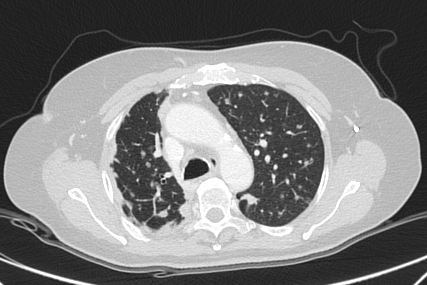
CT of the lungs with intravenous contrast, axial image, lung window settings.
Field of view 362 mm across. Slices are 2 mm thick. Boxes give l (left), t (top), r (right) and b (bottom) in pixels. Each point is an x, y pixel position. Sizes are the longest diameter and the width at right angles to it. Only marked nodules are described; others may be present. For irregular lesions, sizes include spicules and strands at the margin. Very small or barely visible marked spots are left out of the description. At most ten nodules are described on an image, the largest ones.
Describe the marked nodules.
At least 12 nodules are seen on this slice. (1) Nodule, 5 mm, anterior, at (227, 101). (2) 4 mm nodule in the left upper zone, anteriorly, close to the pleura, at (240, 95). (3) Cluster of touching nodules or irregular nodule, 16 by 8 mm, in the left upper zone, posterior, within l=241, t=195, r=259, b=204. (4) 4 mm nodule in the left upper lung, anteriorly, close to the pleura, at (267, 93). (5) 4 by 2 mm nodule in the left upper zone, posterior, at (278, 213). (6) 4 mm nodule in the left upper lung, posteriorly, at (282, 196). (7) 4 mm nodule in the left upper zone, posterior, close to the pleura, at (297, 198). (8) 4 by 2 mm nodule in the left upper lung, posterior, at (300, 187). (9) Nodule, 4 mm, in the left upper lung, at (307, 163). (10) 3 mm nodule in the left upper lung, at (309, 145).